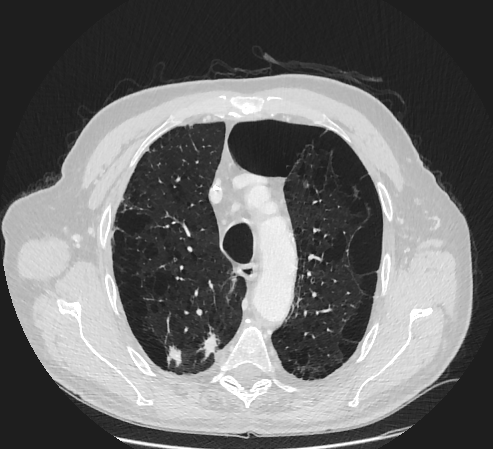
Chest CT with intravenous contrast, whole-chest slice followed by magnified views.
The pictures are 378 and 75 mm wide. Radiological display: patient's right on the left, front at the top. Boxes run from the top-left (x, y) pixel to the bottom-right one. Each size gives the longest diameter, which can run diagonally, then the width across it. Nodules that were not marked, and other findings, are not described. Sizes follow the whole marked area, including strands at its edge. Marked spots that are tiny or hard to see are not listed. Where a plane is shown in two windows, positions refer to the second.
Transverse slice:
At least two nodules are seen on this slice. (1) 18 x 13 mm cluster of touching nodules or irregular nodule in the right upper lung, posteriorly, peripheral, within (167, 346) to (182, 367). (2) 22 x 12 mm irregular nodule or cluster of touching nodules in the right upper lung, posterior, within (203, 332) to (218, 360).
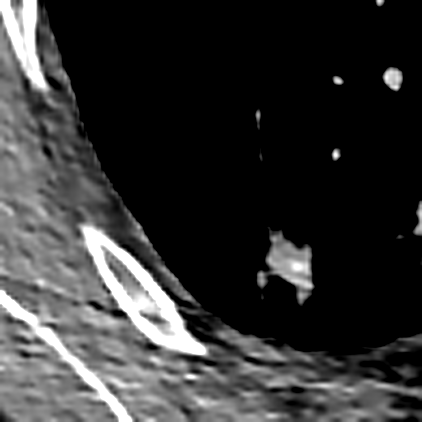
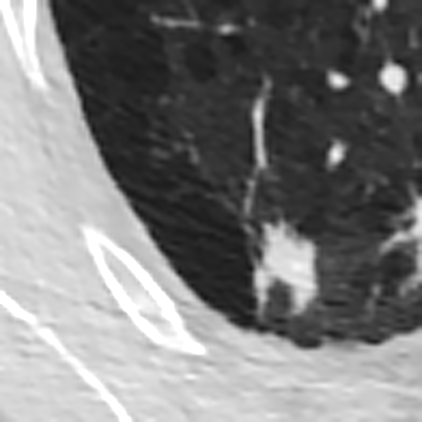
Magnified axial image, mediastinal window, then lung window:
This slice shows a cluster of touching nodules or irregular nodule of about 18 x 13 mm in the lung, peripheral. It is of uniform soft-tissue density and hides the vessels within it. It lies about 4 mm from the chest wall pleura. Its bounding box is (254, 224) to (322, 318).
Conclusion: Multiple pulmonary nodules in the right lung.